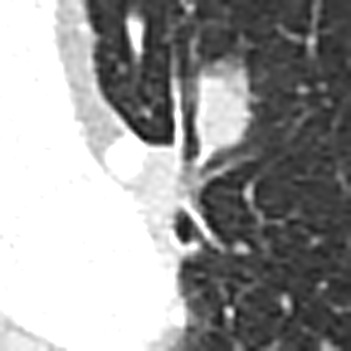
Thoracic CT, targeted transverse slice, lung window.
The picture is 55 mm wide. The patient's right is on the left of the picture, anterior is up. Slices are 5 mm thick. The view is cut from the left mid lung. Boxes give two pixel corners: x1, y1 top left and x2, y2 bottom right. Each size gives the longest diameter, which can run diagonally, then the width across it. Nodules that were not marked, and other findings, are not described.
There is a solid pulmonary nodule in the left mid zone, measuring about 1.3 x 0.8 cm. It is of uniform soft-tissue density and hides the vessels within it. Position: x1=200 y1=63 x2=252 y2=145.